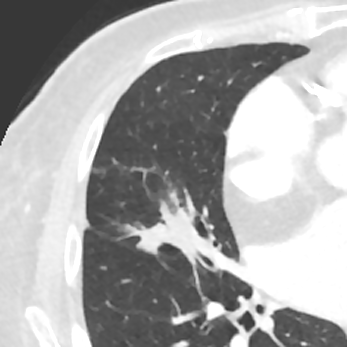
Thoracic CT, series of six magnified axial images, cranial to caudal, lung window settings.
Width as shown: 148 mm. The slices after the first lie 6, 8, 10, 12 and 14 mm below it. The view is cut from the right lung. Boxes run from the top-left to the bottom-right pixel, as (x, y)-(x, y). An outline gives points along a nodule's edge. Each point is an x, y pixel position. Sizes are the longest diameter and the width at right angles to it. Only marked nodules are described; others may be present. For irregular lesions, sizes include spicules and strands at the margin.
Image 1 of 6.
Solid lung mass in the right lung, surrounded by aerated lung, about 3.6 x 2.1 cm. Its outline runs through (135, 231) (147, 249) (155, 250) (166, 240) (180, 247) (193, 262) (196, 250) (214, 259) (211, 243) (196, 234) (191, 216) (181, 209) (177, 216) (162, 209) (166, 226).
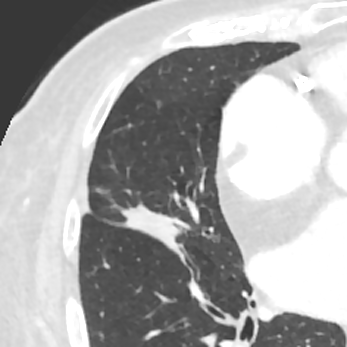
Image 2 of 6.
Solid lung mass in the right lung, about 2.9 x 1.3 cm. Its edge follows (124, 212) (128, 217) (128, 225) (158, 236) (179, 252) (173, 241) (173, 235) (177, 230) (171, 224) (170, 218) (155, 215) (140, 206) (136, 210) (131, 209).
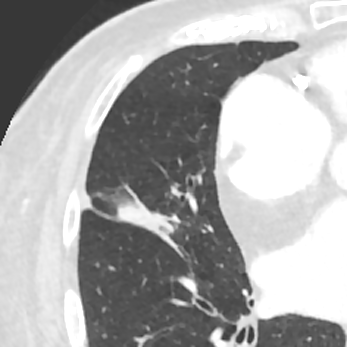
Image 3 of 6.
Solid lung mass in the right lung, about 2.4 x 1.0 cm. Outline: (119, 209) (119, 216) (125, 220) (143, 224) (157, 232) (159, 224) (172, 230) (163, 216) (152, 215) (137, 200) (139, 205) (137, 209) (133, 206).
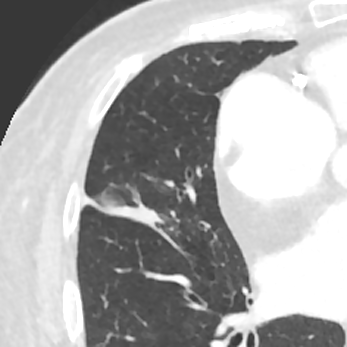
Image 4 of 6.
Solid lung mass in the right lung, about 2.2 x 0.8 cm. Position: (109, 205)-(159, 225).
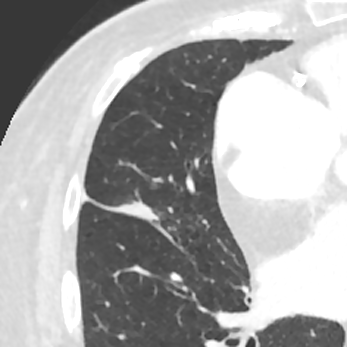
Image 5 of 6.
There is a band-like opacity in the right lung, measuring about 1.8 x 0.6 cm. Position: (115, 203)-(156, 218).
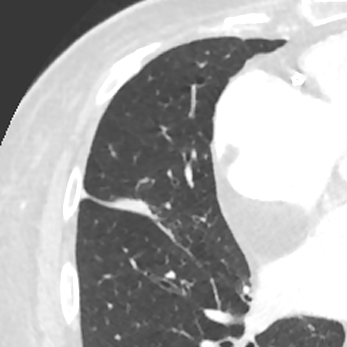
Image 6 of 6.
Elongated, band-like lesion in the right lung, about 1.6 x 0.5 cm. Position: (114, 200)-(150, 215).
Impression: Solid lung mass in the right lung, up to 3.6 cm on these images.